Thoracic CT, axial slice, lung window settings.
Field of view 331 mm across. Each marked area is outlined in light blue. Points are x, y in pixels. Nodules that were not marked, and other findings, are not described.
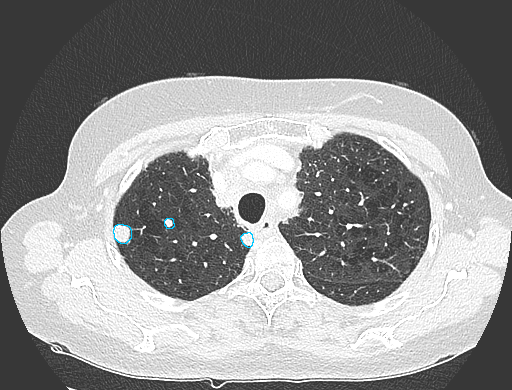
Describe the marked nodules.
There are three pulmonary nodules on this slice. (1) 12 x 11 mm nodule in the upper zone of the right lung, against the costal pleura, at (122, 233). (2) 6 mm nodule in the right upper lung, surrounded by aerated lung, at (169, 222). (3) Nodule, 9 mm, in the right upper zone, abutting the mediastinal or hilar structures, at (247, 239).